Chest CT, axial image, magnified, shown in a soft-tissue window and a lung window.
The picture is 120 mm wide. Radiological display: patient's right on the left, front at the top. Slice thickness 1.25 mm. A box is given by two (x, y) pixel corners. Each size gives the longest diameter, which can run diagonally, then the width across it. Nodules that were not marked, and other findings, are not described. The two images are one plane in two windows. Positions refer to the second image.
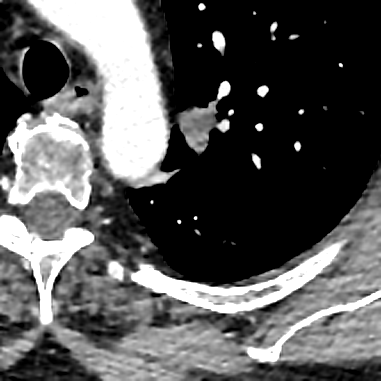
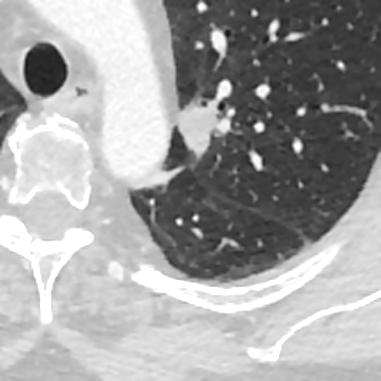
Solid nodule in the lung, about 19 by 11 mm. It is dense throughout, with no ground-glass part. On the soft-tissue window it remains visible, about 40 HU. It lies within (180, 100)-(218, 156).